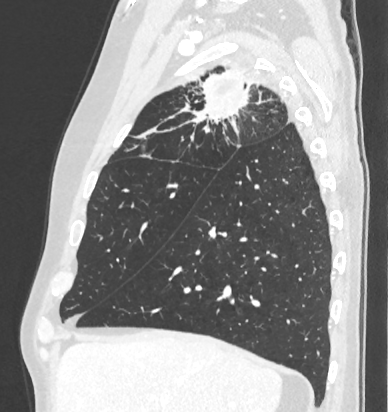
Thoracic CT, sagittal reformat, lung window.
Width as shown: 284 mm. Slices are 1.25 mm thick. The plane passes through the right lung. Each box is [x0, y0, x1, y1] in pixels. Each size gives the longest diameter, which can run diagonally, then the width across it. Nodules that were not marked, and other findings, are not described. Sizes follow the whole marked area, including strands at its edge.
A solid mass is seen in the upper zone of the right lung; it measures about 58 by 36 mm on this plane. Position: [181, 70, 256, 120].